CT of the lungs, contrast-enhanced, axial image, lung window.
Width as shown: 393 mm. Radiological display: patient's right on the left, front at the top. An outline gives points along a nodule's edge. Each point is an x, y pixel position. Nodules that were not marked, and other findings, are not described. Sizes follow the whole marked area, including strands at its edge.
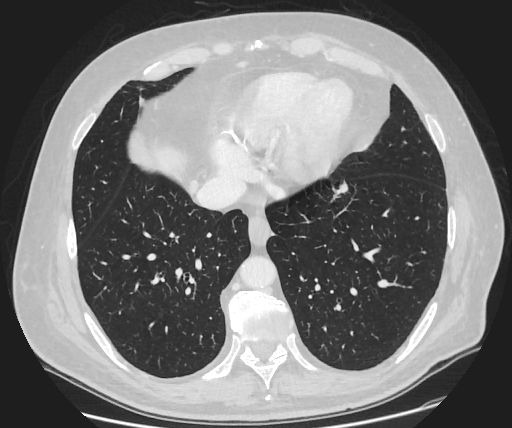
On this image: Irregular nodule or cluster of touching nodules in the left lower lung, about 2.1 x 1.0 cm. Its edge follows 344,180 337,189 334,189 334,195 331,203 339,194 348,191 348,186.